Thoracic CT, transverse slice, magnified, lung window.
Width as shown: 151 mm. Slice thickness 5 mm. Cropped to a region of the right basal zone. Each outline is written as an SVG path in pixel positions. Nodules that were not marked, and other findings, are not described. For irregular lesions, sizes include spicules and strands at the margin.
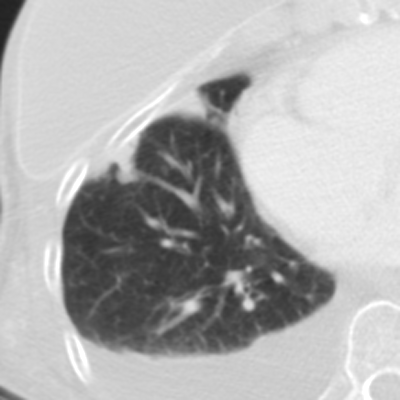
Description: There is an elongated, band-like lesion in the right basal zone, measuring about 54 by 16 mm. It is dense throughout, with no ground-glass part. Outline: M201 90L197 88L134 129L92 171L90 178L116 168V184L135 183L138 149L151 124L172 116L206 123V105Z.